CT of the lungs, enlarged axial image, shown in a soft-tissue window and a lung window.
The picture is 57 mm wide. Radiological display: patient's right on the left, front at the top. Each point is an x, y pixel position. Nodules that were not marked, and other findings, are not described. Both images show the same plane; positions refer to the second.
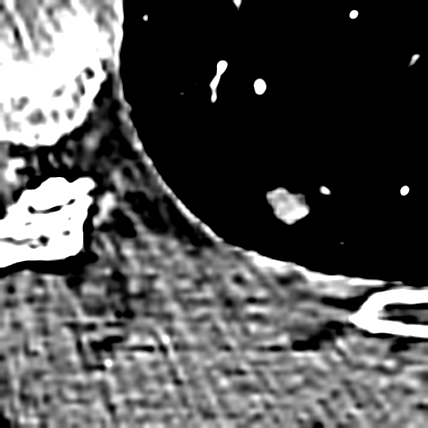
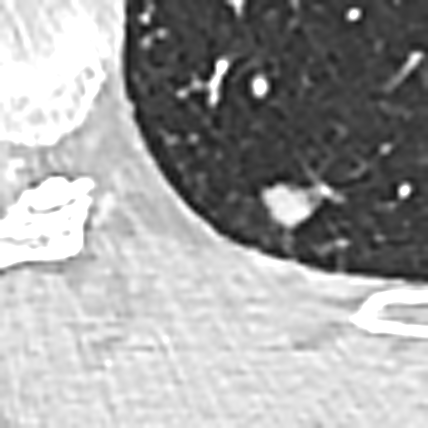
Solid nodule in the lung, peripheral, about 9 x 6 mm. It lies about 4 mm from the chest wall pleura. Location on the image: (292, 208).